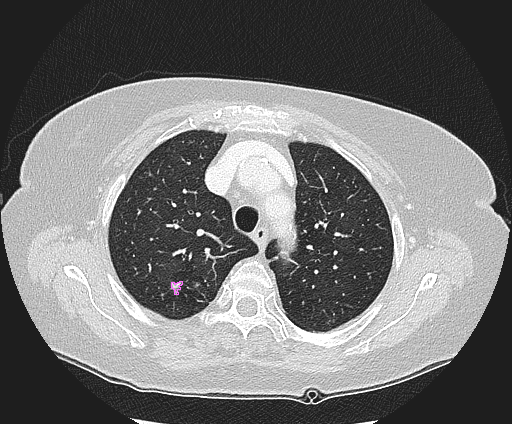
CT of the lungs, axial slice, lung window.
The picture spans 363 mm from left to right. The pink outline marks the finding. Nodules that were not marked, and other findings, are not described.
{"findings": "This slice shows a solid nodule of about 9 by 7 mm in the upper zone of the right lung, posterior, surrounded by aerated lung.", "appearance": "It is of uniform soft-tissue density and hides the vessels within it."}